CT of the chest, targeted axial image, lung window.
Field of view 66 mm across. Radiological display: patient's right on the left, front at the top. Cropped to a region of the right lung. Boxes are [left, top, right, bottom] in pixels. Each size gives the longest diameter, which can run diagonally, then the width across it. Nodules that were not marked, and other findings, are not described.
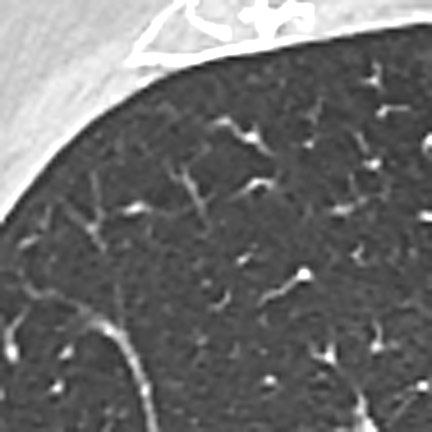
Nodule in the right lung, about 0.4 x 0.2 cm. This slice passes near its upper edge. Location on the image: [124, 204, 149, 220].